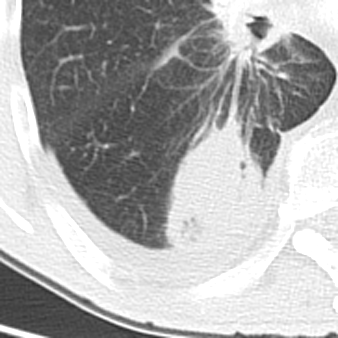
Chest CT, targeted axial image, lung window settings.
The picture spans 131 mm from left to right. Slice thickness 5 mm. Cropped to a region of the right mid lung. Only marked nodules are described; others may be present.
There is a solid lung mass in the mid zone of the right lung, measuring about 56 by 37 mm. It is of uniform soft-tissue density and hides the vessels within it.